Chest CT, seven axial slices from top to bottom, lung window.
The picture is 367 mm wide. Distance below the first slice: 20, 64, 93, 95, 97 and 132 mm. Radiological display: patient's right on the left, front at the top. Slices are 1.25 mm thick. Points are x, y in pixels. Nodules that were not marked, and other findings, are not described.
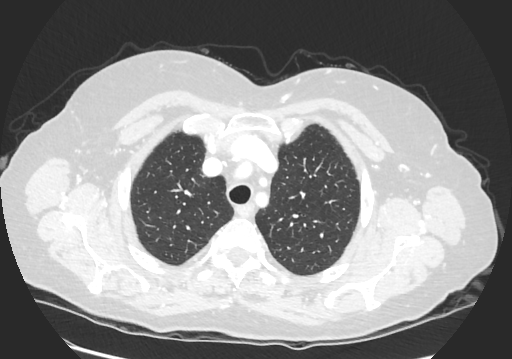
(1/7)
No nodule is recorded at this level.
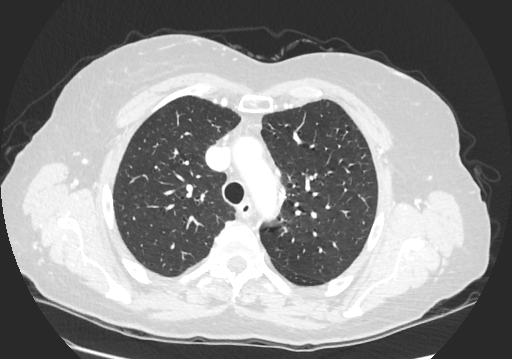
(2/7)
A nodule is seen in the right upper lobe; it measures about 0.2 x 0.2 cm on this slice. This slice passes near its lower edge. It lies at (135, 197).
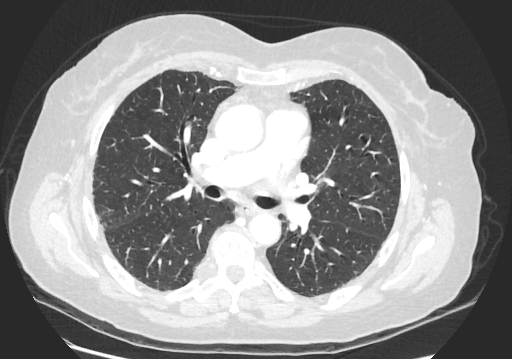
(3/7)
No marked nodule on this slice.
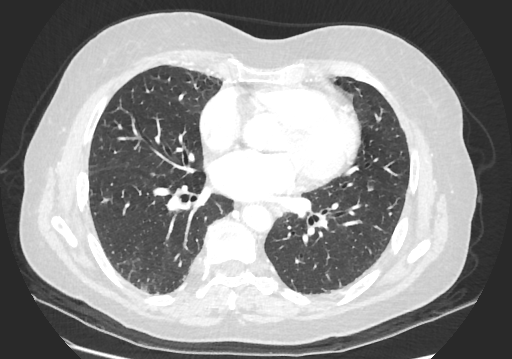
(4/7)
There are two pulmonary nodules on this slice. (1) 0.4 x 0.3 cm lesion in the left lung, away from the chest wall, at (369, 189). (2) Nodule, 0.3 x 0.3 cm, in the left lung, peripheral, at (390, 214).
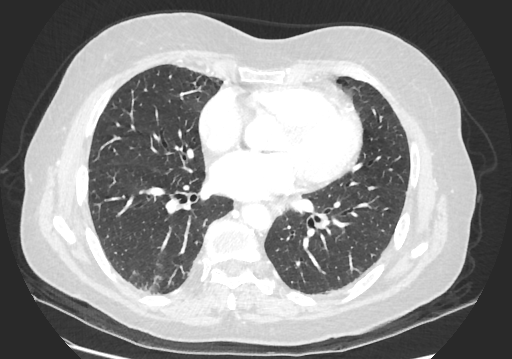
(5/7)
This slice shows a lesion of about 0.5 x 0.4 cm in the left lung, away from the chest wall. Position: (371, 188).
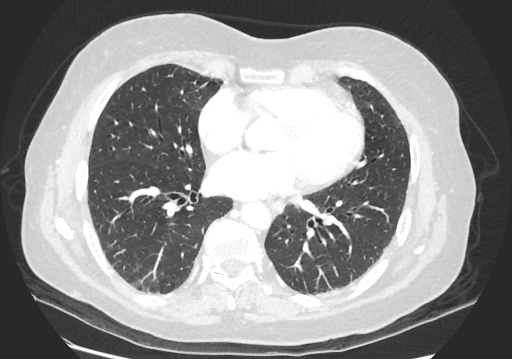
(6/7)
There is a lesion in the left lung, measuring about 0.3 x 0.2 cm. It is larger on the slices above. Location on the image: (371, 188).
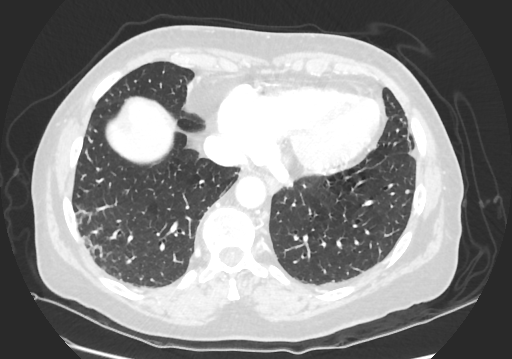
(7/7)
A nodule is seen in the lower zone of the left lung, close to the pleura; it measures about 0.4 x 0.4 cm on this slice. It lies at (408, 191).
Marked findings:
Four nodules are seen on these slices in both lungs.